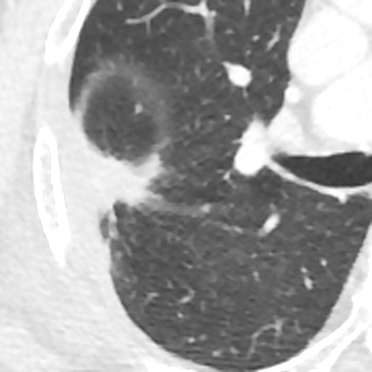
CT of the lungs, magnified transverse slice, lung window (level -600, width 1500 HU).
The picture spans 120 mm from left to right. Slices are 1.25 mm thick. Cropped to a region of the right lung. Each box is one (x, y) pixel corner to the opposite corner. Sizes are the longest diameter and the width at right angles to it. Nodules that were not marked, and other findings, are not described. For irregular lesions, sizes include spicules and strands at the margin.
Description: This slice shows a solid lung mass of about 3.9 x 3.0 cm in the right lung. Position: (71, 110) to (164, 228).